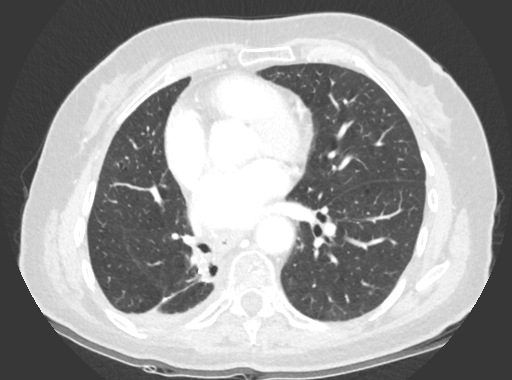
Thoracic CT, axial image, lung window settings.
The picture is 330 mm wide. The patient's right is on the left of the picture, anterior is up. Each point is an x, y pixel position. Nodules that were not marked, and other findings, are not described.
{"findings": "This slice shows a nodule of about 4 mm in the left lung, posterior, subpleural.", "position": "It lies at (370, 293)."}